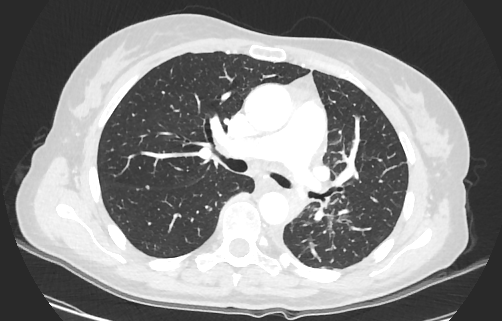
Chest CT with intravenous contrast, series of six axial images, cranial to caudal, lung window settings.
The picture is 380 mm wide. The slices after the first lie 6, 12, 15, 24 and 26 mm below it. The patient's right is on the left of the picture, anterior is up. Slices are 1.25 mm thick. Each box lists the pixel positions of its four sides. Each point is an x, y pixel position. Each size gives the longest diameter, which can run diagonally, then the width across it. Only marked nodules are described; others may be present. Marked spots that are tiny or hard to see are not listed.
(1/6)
This slice shows three pulmonary nodules. (1) 0.3 x 0.2 cm nodule in the right mid zone, at (112, 150). (2) Nodule, 0.4 x 0.4 cm, in the right mid lung, at (148, 186). (3) 0.3 x 0.2 cm nodule in the right mid lung, posteriorly, at (211, 209).
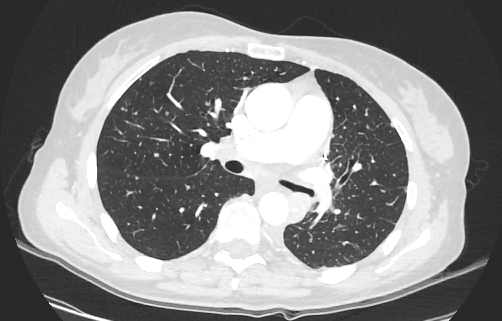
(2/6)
There are seven pulmonary nodules on this slice. (1) 0.6 x 0.4 cm nodule in the right mid zone, anterior, subpleural, within left=121, top=107, right=127, bottom=112. (2) Nodule, 0.4 x 0.3 cm, in the right mid lung, away from the chest wall, at (137, 178). (3) 0.5 x 0.4 cm nodule in the right mid lung, at (156, 155). (4) Nodule, 0.4 x 0.4 cm, in the mid zone of the right lung, at (167, 114). (5) Nodule, 0.4 x 0.4 cm, in the right mid lung, away from the chest wall, at (188, 188). (6) Nodule, 0.4 x 0.3 cm, anterior, at (244, 78). (7) Nodule, 0.4 x 0.3 cm, in the left mid lung, posterior, at (368, 226).
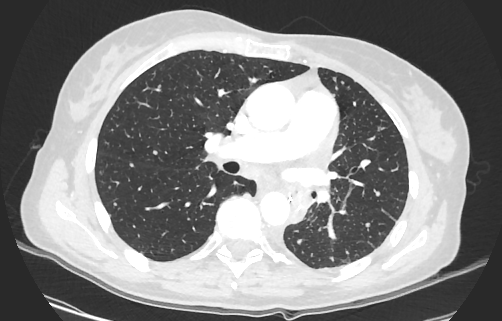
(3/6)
There are six pulmonary nodules on this slice. (1) 0.4 x 0.3 cm nodule in the right mid lung, peripheral, at (109, 186). (2) Nodule, 0.4 x 0.4 cm, in the right mid lung, posterior, close to the pleura, at (115, 203). (3) 0.5 x 0.4 cm nodule in the mid zone of the right lung, surrounded by aerated lung, at (132, 164). (4) Nodule, 0.4 x 0.4 cm, in the mid zone of the right lung, at (155, 153). (5) 0.5 x 0.4 cm nodule in the mid zone of the left lung, posterior, at (368, 225). (6) 0.6 x 0.5 cm nodule in the left mid zone, away from the chest wall, within left=375, top=191, right=381, bottom=197.
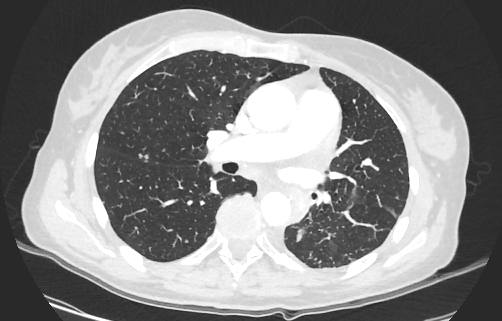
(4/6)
This slice shows at least two nodules. (1) Irregular nodule or cluster of touching nodules, 1.0 x 0.7 cm, in the right mid zone, surrounded by aerated lung, within left=139, top=154, right=150, bottom=163. (2) 0.4 x 0.3 cm nodule in the right mid lung, posteriorly, at (186, 241).
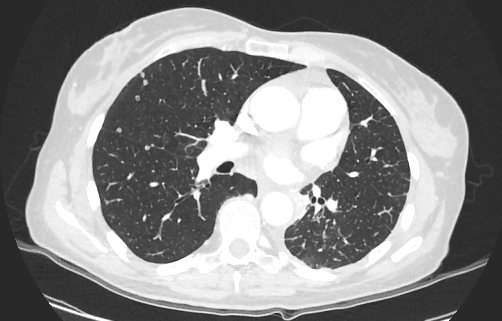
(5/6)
This slice shows seven pulmonary nodules. (1) 0.3 x 0.2 cm nodule in the mid zone of the right lung, at (107, 202). (2) Nodule, 0.4 x 0.4 cm, in the right mid zone, at (119, 130). (3) Nodule, 0.5 x 0.4 cm, in the right mid lung, anterior, at (138, 98). (4) 0.4 x 0.3 cm nodule in the right mid zone, anteriorly, at (142, 74). (5) Nodule, 0.5 x 0.4 cm, in the right mid zone, anterior, at (146, 82). (6) Nodule, 0.8 x 0.4 cm, in the right mid zone, surrounded by aerated lung, within left=144, top=144, right=154, bottom=150. (7) Nodule, 0.3 x 0.3 cm, in the left mid zone, at (366, 125).
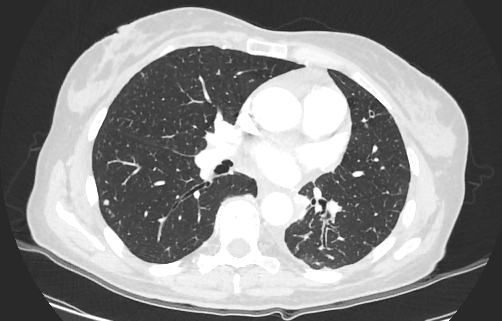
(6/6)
This slice shows at least three nodules. (1) Nodule, 0.5 x 0.5 cm, in the mid zone of the right lung, close to the pleura, at (106, 202). (2) Nodule, 0.3 x 0.2 cm, in the mid zone of the left lung, at (367, 126). (3) Nodule, 0.7 x 0.5 cm, in the left lung, anteriorly, subpleural, within left=369, top=110, right=375, bottom=118.
IMPRESSION: Multiple pulmonary nodules in both lungs.